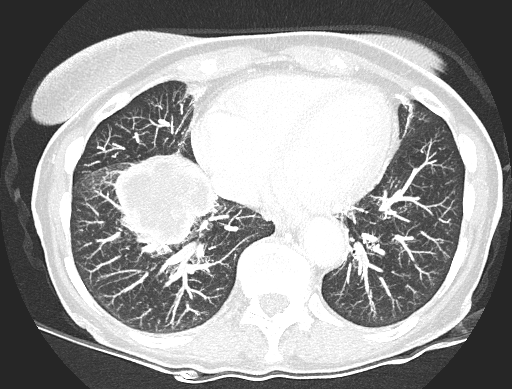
Chest CT, contrast-enhanced, axial MIP over 10 mm, lung window settings.
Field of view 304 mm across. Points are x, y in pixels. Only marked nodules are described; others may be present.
Findings: A solid mass is seen in the lower zone of the right lung; it measures about 6.2 x 5.7 cm on this projection. It lies at (160, 198).
Impression: Lower zone of the right lung: solid mass, 6.2 cm.